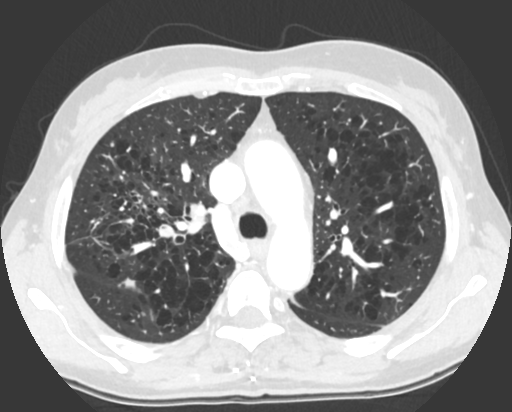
CT of the chest, contrast-enhanced, series of six axial images, cranial to caudal, lung window (level -600, width 1500 HU).
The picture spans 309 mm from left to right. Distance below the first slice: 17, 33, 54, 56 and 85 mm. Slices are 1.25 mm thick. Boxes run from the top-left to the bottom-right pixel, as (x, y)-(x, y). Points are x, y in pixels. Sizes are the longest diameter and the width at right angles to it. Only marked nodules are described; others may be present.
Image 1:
This slice shows a pulmonary nodule of about 5 x 3 mm in the upper zone of the right lung, posterior, surrounded by aerated lung. Location on the image: (126, 280)-(133, 284).
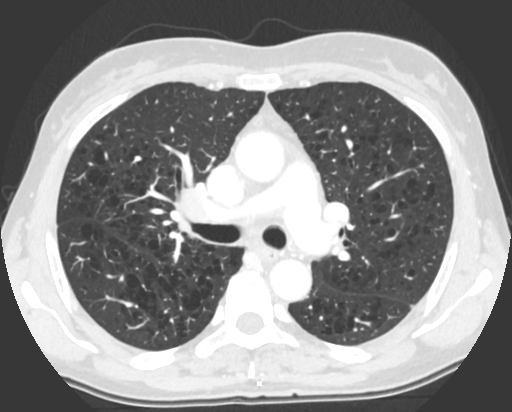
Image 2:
No nodule is recorded at this level.
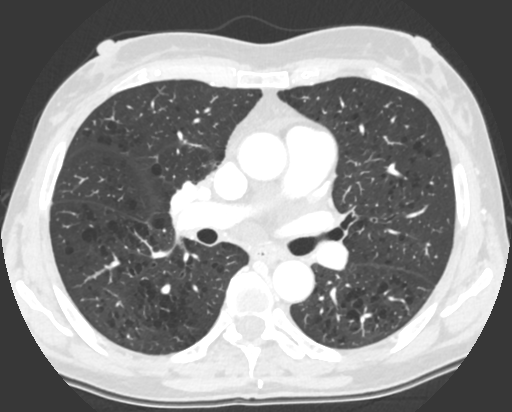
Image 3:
No marked nodule on this slice.
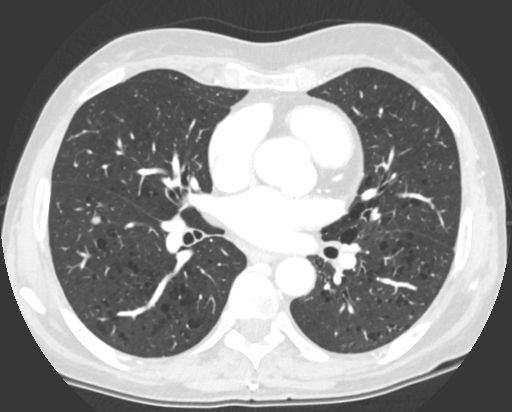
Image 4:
This slice shows a solid pulmonary nodule of about 3 mm in the right lung. It is larger on the slices below. Position: (95, 220).
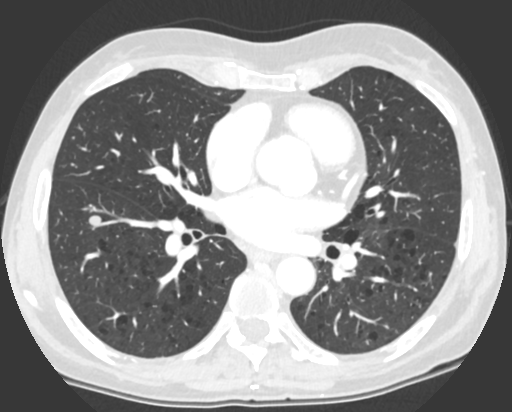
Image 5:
There is an ovoid solid pulmonary nodule in the right lung, surrounded by aerated lung, measuring about 8 x 6 mm. It lies within (90, 216)-(101, 225).
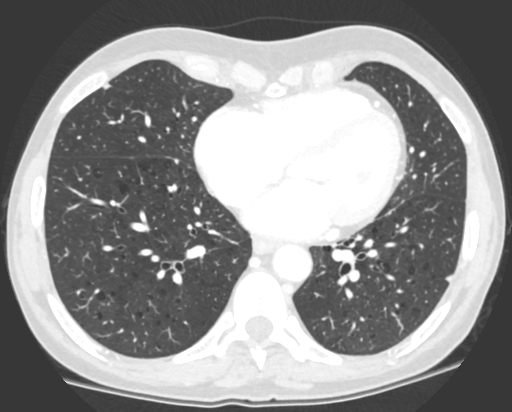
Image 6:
No nodule is marked on this slice.
IMPRESSION: These slices show two nodules in the right lung.